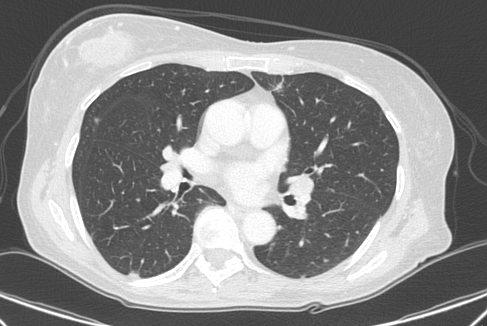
Chest CT with intravenous contrast, axial slice, lung window (level -600, width 1600 HU).
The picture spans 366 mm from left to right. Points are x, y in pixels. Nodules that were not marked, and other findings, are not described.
{"findings": "There are four pulmonary nodules on this slice. (1) Lung nodule, 6 by 4 mm, in the right mid lung, anterior, subpleural, at (97, 120). (2) Lung nodule, 10 by 7 mm, in the right mid zone, posterior, abutting the pleura, at (133, 275). (3) Lung nodule, 4 mm, in the mid zone of the right lung, at (138, 199). (4) 12 by 6 mm solid lung nodule in the left mid lung, anterior, at (279, 88).", "impression": "Multiple pulmonary nodules in both lungs, up to 12 mm here."}